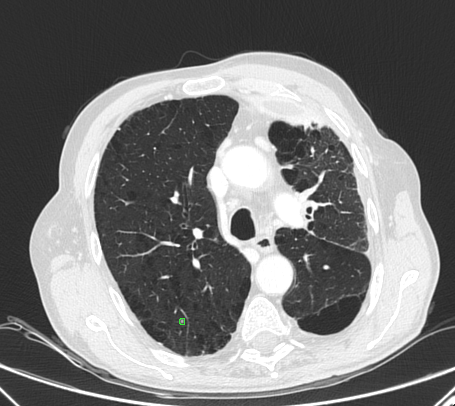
Chest CT, contrast-enhanced, axial slice, lung window settings.
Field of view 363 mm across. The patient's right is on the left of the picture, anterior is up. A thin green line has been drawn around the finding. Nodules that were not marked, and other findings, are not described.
A nodule is seen in the right upper zone, posterior, away from the chest wall; it measures about 4 mm on this slice.